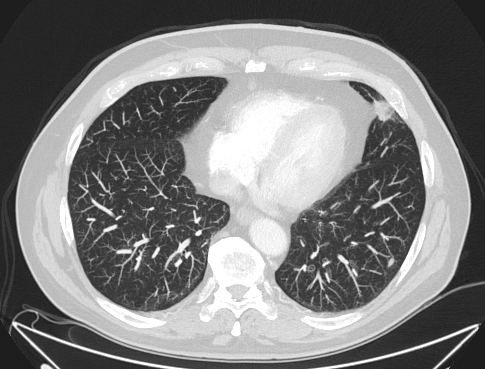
CT of the chest, contrast-enhanced, axial MIP over 8 mm, lung window.
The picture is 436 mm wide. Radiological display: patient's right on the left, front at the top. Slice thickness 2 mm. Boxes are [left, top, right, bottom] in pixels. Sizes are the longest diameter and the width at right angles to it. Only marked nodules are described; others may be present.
FINDINGS: There is an oval nodule in the left lower lobe, posterior, measuring about 13 by 7 mm. It lies within [388, 256, 395, 268].
Conclusion: Left lower lobe: nodule, 13 mm.